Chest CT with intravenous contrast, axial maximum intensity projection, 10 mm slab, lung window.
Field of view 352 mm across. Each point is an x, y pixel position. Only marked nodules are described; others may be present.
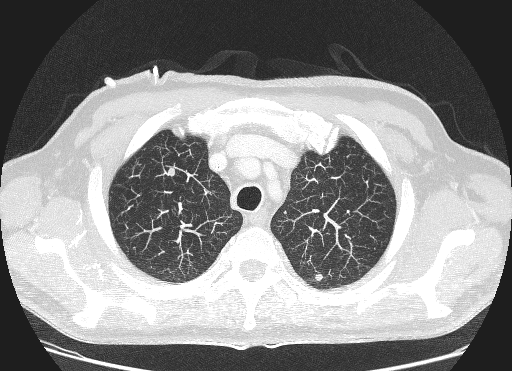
Two nodules are seen on this projection. (1) Solid nodule, 0.8 x 0.6 cm, in the upper zone of the right lung, anteriorly, at (172, 171). (2) 0.6 x 0.5 cm nodule in the left upper lung, posteriorly, at (319, 277).